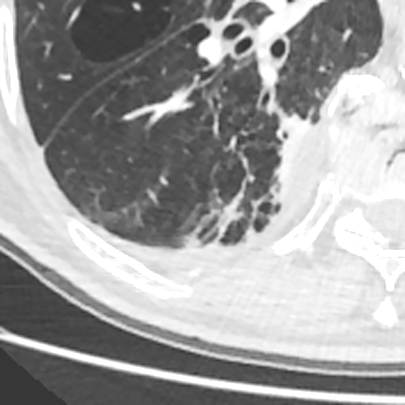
Thoracic CT, series of seven magnified axial images, cranial to caudal, lung window settings.
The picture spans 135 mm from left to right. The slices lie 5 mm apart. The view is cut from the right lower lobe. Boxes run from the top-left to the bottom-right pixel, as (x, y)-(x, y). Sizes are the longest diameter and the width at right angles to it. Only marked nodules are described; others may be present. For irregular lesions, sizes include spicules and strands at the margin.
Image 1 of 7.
Solid mass in the right lower lobe, about 34 by 16 mm. This slice passes near its upper edge. It lies within (279, 120)-(321, 217).
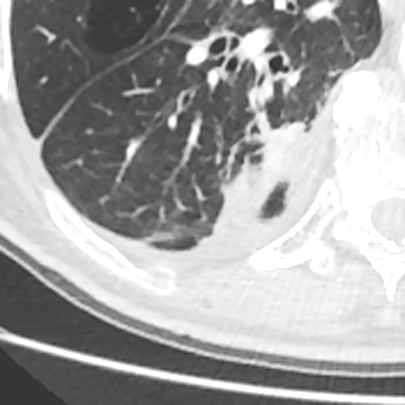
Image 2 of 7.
The mass measures about 68 by 30 mm here. It lies within (192, 105)-(333, 259).
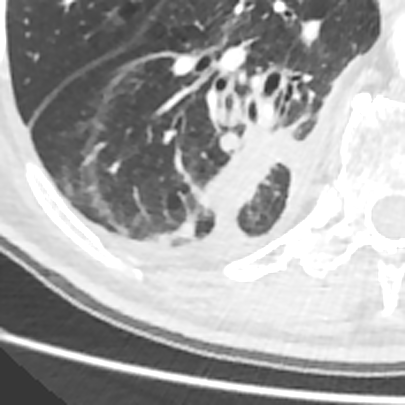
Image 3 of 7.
At this level it is about 65 by 31 mm. It lies within (189, 109)-(326, 257).
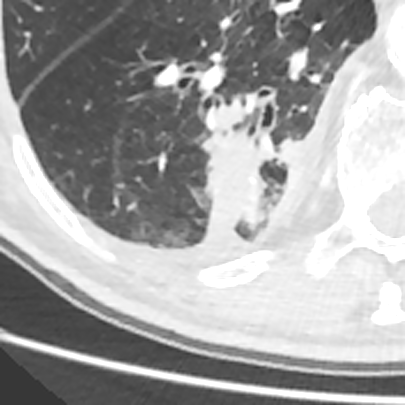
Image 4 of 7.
At this level it is about 49 by 24 mm. It lies within (203, 104)-(273, 248).
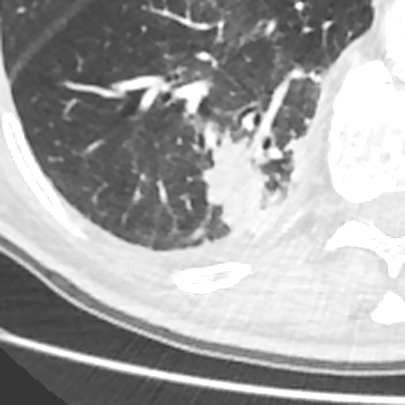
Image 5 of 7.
About 29 by 22 mm here. It is larger on the slices above. Position: (207, 144)-(267, 229).
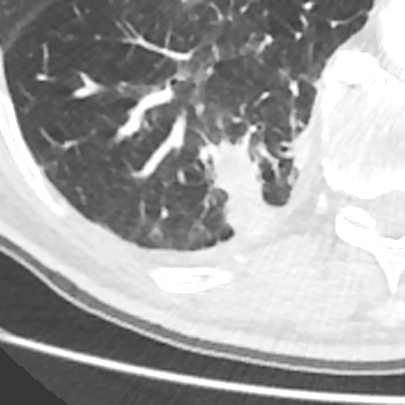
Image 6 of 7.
The mass measures about 32 by 16 mm here. It is larger on the slices above. Position: (214, 146)-(275, 236).
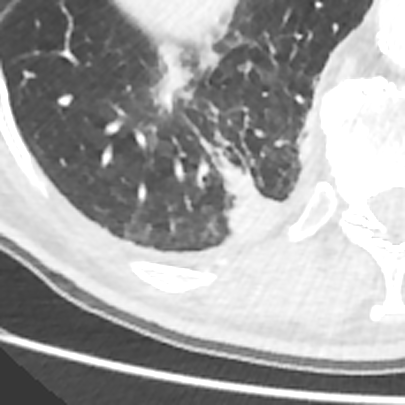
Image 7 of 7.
The mass measures about 26 by 22 mm here. This slice passes near its lower edge. Location on the image: (226, 170)-(287, 241).
IMPRESSION: Solid mass in the right lower lobe. It has a volume of about 20 mL and a craniocaudal extent of 35 mm. A lung mass over 3 cm is treated as cancer until proven otherwise and usually needs PET/CT and tissue sampling.